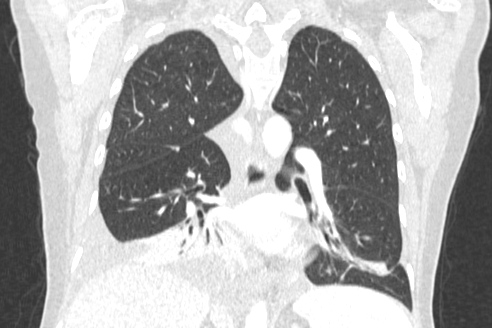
CT of the lungs, contrast-enhanced, coronal reformatted image, lung window settings.
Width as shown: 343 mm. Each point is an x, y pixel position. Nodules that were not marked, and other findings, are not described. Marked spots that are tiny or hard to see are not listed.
{"findings": "This plane shows a nodule of about 0.3 x 0.3 cm in the right lung.", "position": "(177, 149)."}